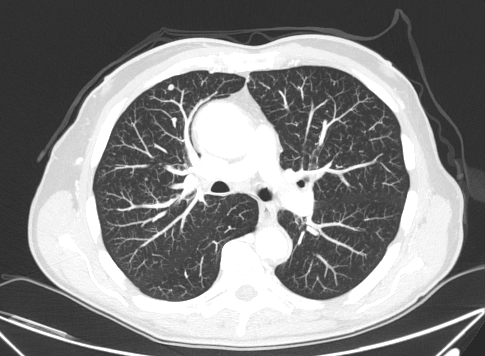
CT of the lungs with intravenous contrast, axial MIP over 10 mm, lung window (level -550, width 1400 HU).
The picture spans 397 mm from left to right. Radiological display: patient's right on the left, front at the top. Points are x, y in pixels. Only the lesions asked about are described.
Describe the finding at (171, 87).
Nodule in the right mid lung, anteriorly, about 8 by 6 mm.